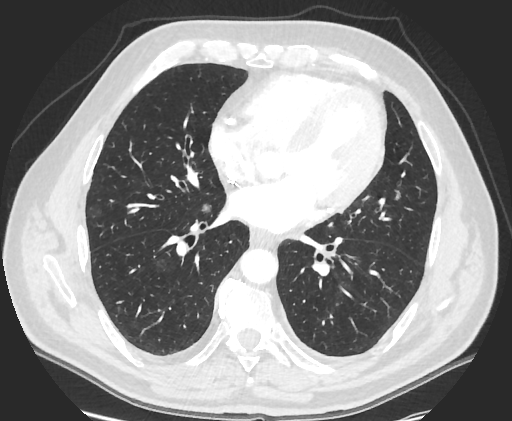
Thoracic CT with intravenous contrast, transverse slice at the level of the lower lung zones, lung window (level -550, width 1400 HU).
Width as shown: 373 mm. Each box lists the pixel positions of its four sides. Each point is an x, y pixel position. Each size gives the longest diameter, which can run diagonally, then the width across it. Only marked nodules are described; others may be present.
Two nodules are seen on this slice. (1) 0.6 x 0.6 cm nodule in the lower zone of the right lung, within left=203, top=205, right=210, bottom=212. (2) Nodule, 0.4 x 0.3 cm, in the lower zone of the left lung, at (398, 196).